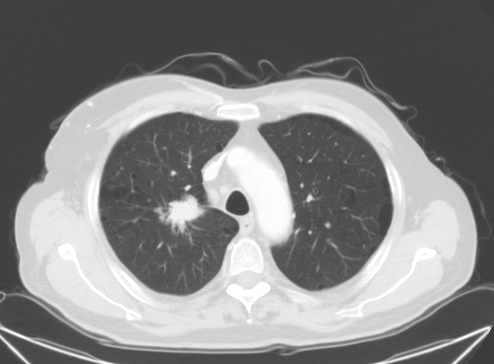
Thoracic CT with intravenous contrast, series of five axial images, cranial to caudal, lung window (level -600, width 1600 HU).
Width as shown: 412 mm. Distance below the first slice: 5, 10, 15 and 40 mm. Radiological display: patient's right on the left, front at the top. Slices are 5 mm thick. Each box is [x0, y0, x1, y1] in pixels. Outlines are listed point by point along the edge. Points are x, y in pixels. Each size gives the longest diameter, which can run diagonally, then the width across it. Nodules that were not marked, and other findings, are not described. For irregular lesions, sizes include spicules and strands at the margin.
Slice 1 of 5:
Solid mass in the right upper zone, about 27 x 20 mm. It is dense throughout, with no ground-glass part. Its bounding box is [169, 198, 200, 224].
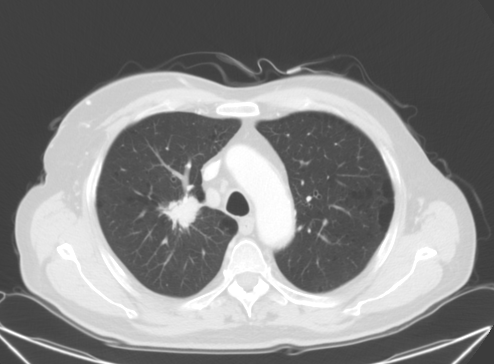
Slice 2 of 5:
At this level it is about 32 x 26 mm. This is its widest level. Location on the image: [164, 195, 201, 226].
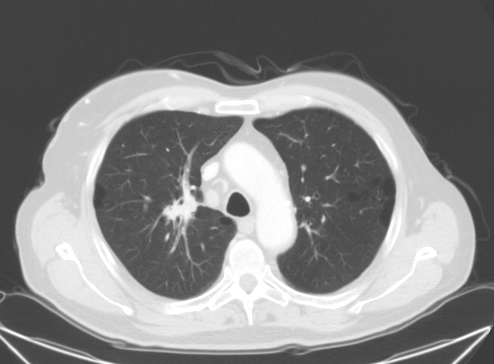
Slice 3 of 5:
About 35 x 26 mm here. Outline: 184,179 184,203 178,205 177,201 174,202 170,210 167,207 164,211 173,219 179,214 181,219 183,216 186,220 198,204 189,195.
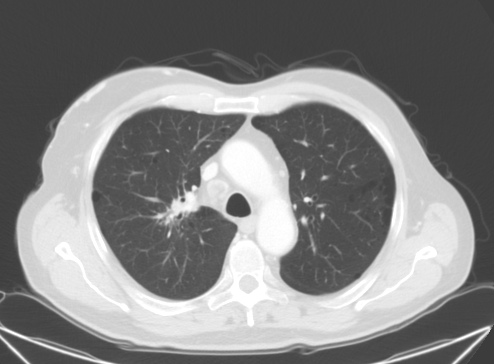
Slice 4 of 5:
About 14 x 10 mm here. Position: [172, 199, 184, 215].
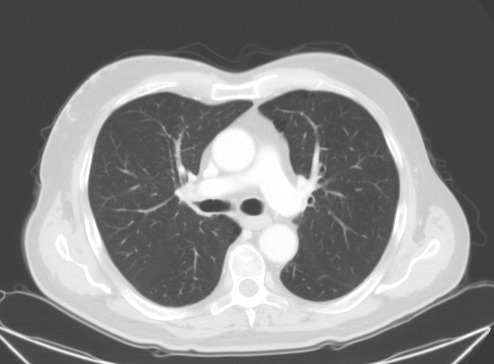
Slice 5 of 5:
No marked nodule on this slice.
Conclusion: Solid mass in the right upper lung, up to 35 mm on these images.